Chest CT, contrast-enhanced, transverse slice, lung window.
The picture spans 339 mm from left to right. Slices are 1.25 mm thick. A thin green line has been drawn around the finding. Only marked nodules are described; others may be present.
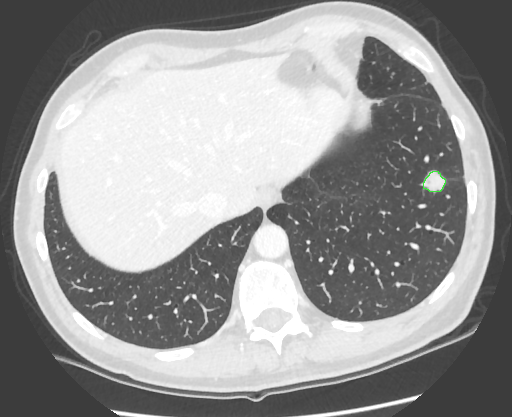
A solid nodule is seen in the lower zone of the left lung; it measures about 14 x 13 mm on this slice.